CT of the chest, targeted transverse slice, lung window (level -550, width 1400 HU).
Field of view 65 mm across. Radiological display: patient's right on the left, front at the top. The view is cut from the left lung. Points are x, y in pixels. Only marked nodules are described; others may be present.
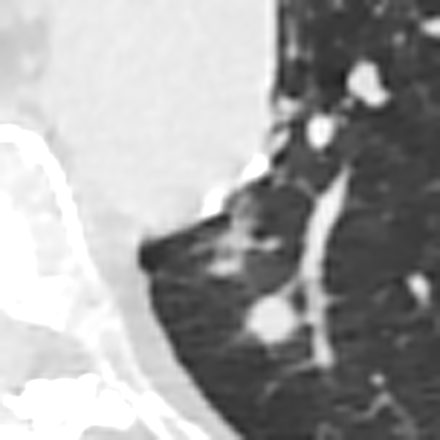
FINDINGS: Solid lung nodule in the left lung, surrounded by aerated lung, about 7 mm. It is dense throughout, with no ground-glass part. It lies at (273, 323).